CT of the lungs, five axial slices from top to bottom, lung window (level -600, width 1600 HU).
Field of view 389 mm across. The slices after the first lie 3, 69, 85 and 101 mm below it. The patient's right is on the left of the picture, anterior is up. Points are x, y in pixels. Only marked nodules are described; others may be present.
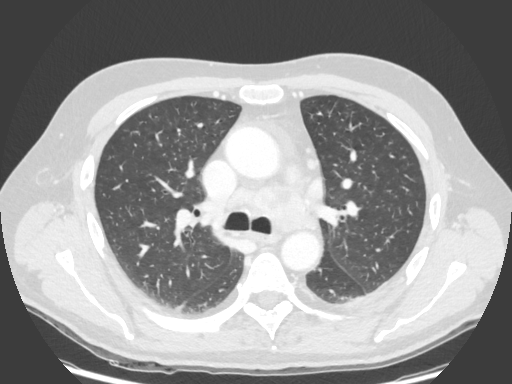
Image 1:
No marked nodule on this slice.
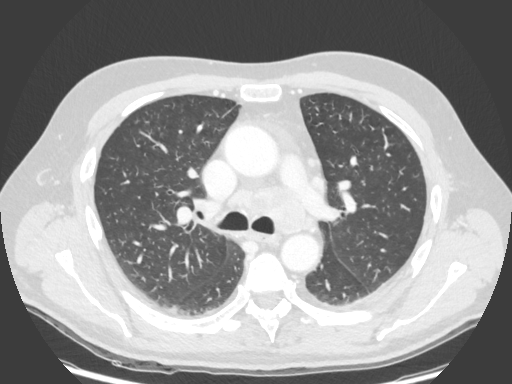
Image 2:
No marked nodule on this slice.
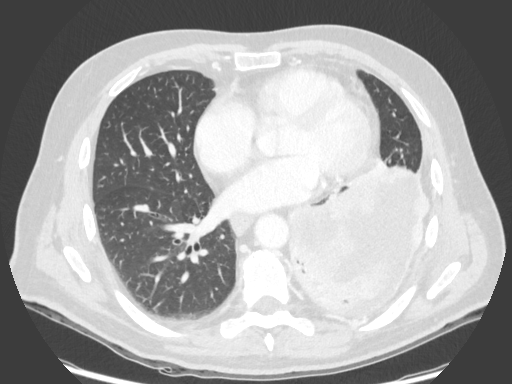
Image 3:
This slice shows a solid mass of about 123 x 98 mm in the left lung, against the costal pleura. It lies at (350, 254).
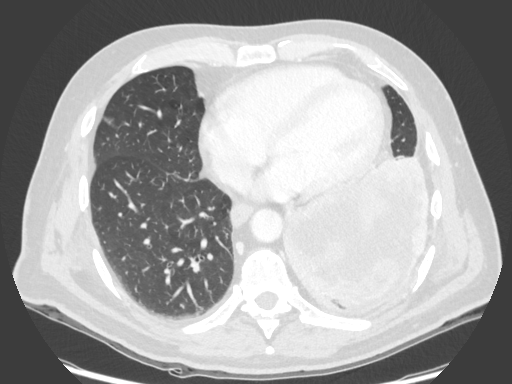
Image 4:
This slice shows a solid mass of about 131 x 100 mm in the left lung, abutting the pleura. It is of uniform soft-tissue density and hides the vessels within it. Position: (353, 247).
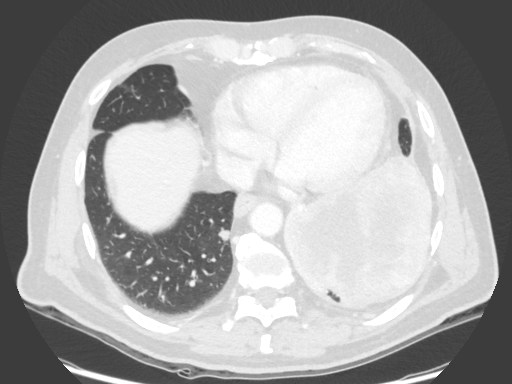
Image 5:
Solid mass in the left lung, in contact with the chest wall pleura, about 128 x 109 mm. Position: (364, 243).
Impression: Solid mass in the left lung, up to 131 mm on these images.